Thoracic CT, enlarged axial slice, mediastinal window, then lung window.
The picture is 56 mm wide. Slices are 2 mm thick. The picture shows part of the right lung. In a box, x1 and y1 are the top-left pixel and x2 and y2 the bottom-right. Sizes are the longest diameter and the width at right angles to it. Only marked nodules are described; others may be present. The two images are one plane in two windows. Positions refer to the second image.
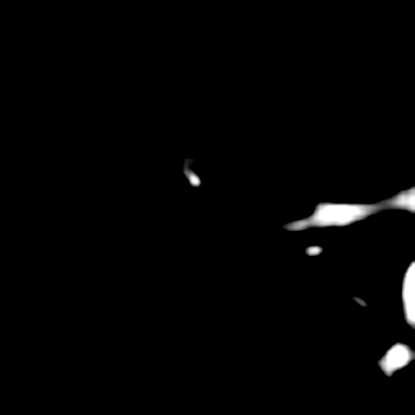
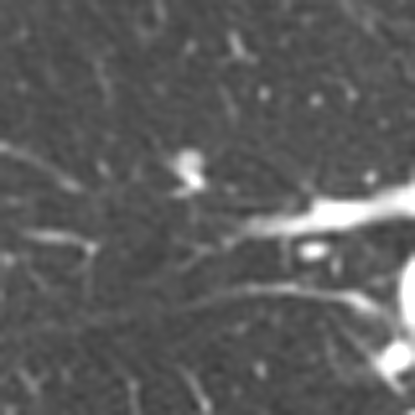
FINDINGS: A nodule is seen in the right lung, away from the chest wall; it measures about 4 mm on this slice. Location on the image: x1=182 y1=151 x2=206 y2=175.
Conclusion: Right lung: nodule, 3 mm in average diameter.